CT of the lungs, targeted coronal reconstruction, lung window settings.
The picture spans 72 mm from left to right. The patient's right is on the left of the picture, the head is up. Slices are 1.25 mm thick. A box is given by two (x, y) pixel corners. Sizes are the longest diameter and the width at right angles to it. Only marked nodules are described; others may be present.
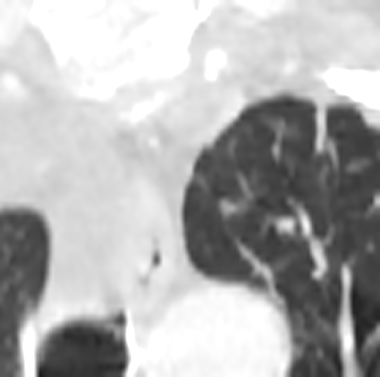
A nodule is seen in the lung; it measures about 2 mm on this plane. Location on the image: (224, 205)-(235, 217).